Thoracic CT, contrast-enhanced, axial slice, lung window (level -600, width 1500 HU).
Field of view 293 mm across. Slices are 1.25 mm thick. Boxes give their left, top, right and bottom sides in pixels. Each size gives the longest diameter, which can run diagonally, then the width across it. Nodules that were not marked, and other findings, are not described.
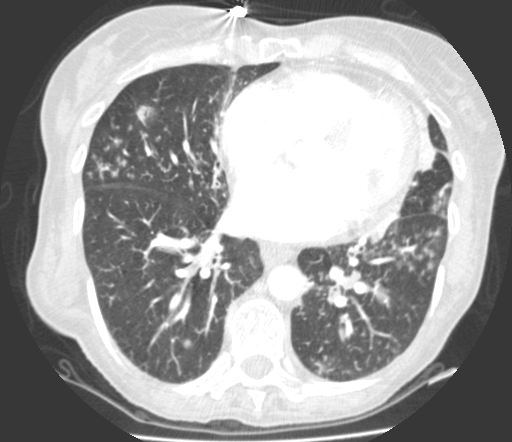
Findings: A solid nodule is seen in the right lung, posterior; it measures about 7 mm on this slice. Position: left=182, top=339, right=193, bottom=350.